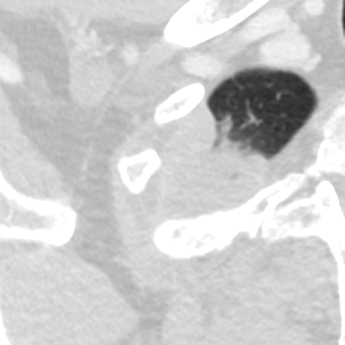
Thoracic CT, enlarged axial slice, lung window (level -450, width 1500 HU).
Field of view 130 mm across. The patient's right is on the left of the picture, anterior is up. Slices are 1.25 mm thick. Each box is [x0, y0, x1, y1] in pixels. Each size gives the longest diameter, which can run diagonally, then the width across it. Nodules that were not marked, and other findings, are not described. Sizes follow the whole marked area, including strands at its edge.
{"findings": "There is a solid mass in the lung, measuring about 41 x 40 mm.", "position": "[163, 102, 266, 210]."}